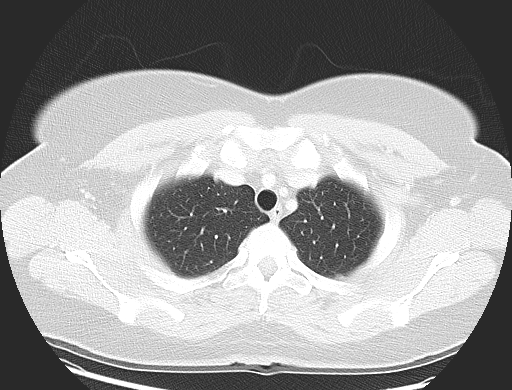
Thoracic CT, whole-chest slice followed by magnified views.
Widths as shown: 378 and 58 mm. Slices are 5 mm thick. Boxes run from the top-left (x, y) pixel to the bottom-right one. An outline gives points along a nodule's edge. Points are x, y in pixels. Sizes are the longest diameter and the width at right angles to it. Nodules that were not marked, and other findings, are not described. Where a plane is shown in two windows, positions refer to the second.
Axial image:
Nodule in the left upper lobe, posteriorly, against the costal pleura, about 7 x 5 mm. It lies within (335, 273) to (344, 279).
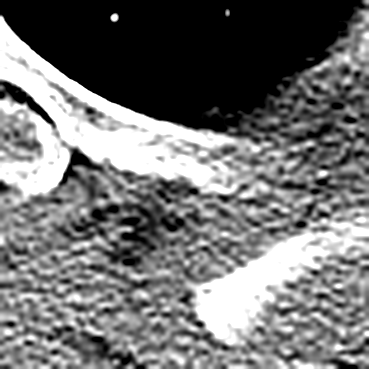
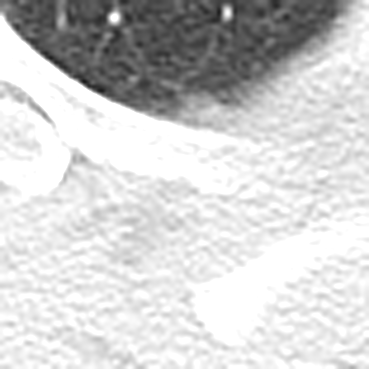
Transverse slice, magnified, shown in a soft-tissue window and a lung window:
This slice shows a nodule of about 7 x 5 mm in the lung, against the costal pleura. Its edge follows 180,115 190,122 220,112 224,104 204,90 192,90.
Summary: Nodule in the left upper lobe, up to 7 mm on these images.